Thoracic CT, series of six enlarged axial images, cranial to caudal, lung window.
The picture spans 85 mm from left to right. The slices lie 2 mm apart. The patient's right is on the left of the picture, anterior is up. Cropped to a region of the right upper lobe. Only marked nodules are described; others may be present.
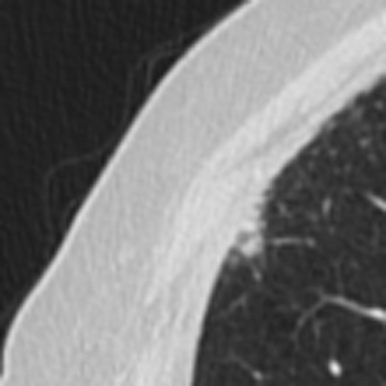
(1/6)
A solid lung nodule is seen in the right upper lobe; it measures about 16 x 8 mm on this slice.
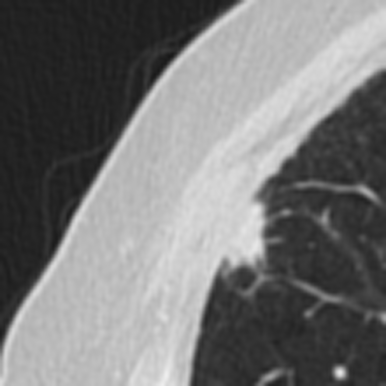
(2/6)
Solid lung nodule in the right upper lobe, in contact with the chest wall pleura, about 17 x 9 mm. It is dense throughout, with no ground-glass part.
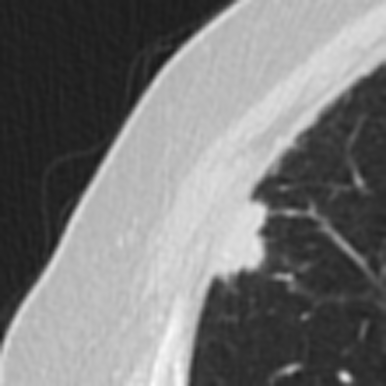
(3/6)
There is a solid lung nodule in the right upper lobe, in contact with the chest wall pleura, measuring about 19 x 10 mm.
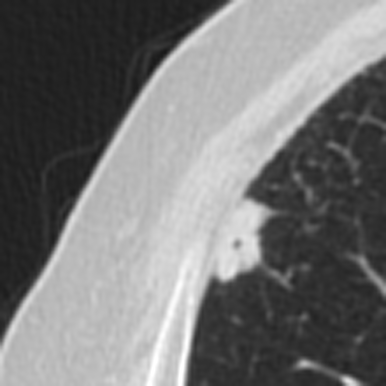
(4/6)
This slice shows a solid lung nodule of about 20 x 9 mm in the right upper lobe, abutting the pleura.
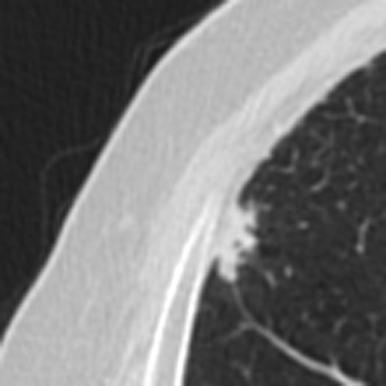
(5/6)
There is a solid lung nodule in the right upper lobe, against the costal pleura, measuring about 19 x 8 mm.
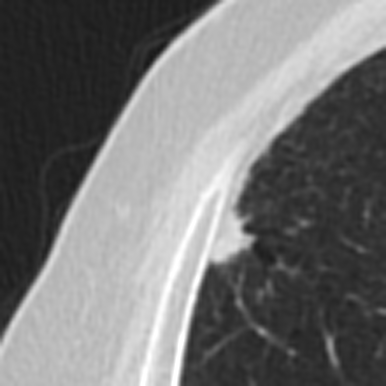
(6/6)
Solid lung nodule in the right upper lobe, about 13 x 8 mm.
Conclusion: Solid lung nodule in the right upper lobe. It measures 20 x 9 mm on its widest slice and 12 mm from top to bottom, volume about 1.3 mL.